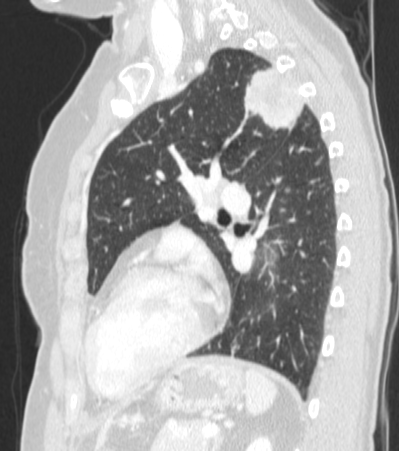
CT of the chest, contrast-enhanced, sagittal reformat, lung window (level -500, width 1500 HU).
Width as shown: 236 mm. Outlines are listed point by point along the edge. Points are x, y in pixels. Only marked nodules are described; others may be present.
{"findings": "Solid mass in the upper zone, posterior, about 4.1 x 3.3 cm.", "position": "Its outline runs through 257,69 244,96 246,109 260,116 271,129 292,129 304,98 296,90 285,86 271,66.", "impression": "4.1 cm solid mass in the upper zone."}